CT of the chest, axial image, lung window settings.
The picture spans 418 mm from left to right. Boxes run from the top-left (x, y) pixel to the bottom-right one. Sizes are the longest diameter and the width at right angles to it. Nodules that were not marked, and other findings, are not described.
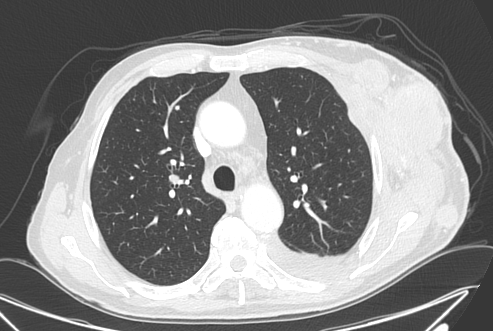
- Findings: This slice shows a solid lesion of about 1.0 x 0.8 cm in the right upper lobe, surrounded by aerated lung.
- Position: (169, 175) to (180, 184).